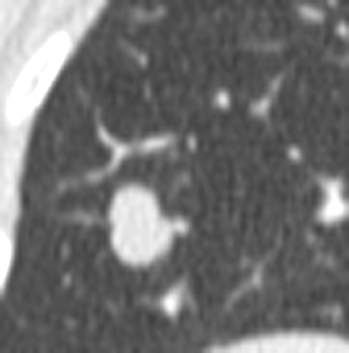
Chest CT, sagittal reformatted image, magnified, lung window (level -600, width 1500 HU).
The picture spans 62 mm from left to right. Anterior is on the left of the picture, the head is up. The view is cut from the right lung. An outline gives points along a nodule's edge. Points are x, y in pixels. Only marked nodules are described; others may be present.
On this image: This plane shows a solid nodule of about 16 by 12 mm in the right lung. Its outline runs through 119,185 109,205 112,250 128,268 154,268 173,248 174,222 164,214 150,185.
Impression: 16 mm solid nodule in the right lung.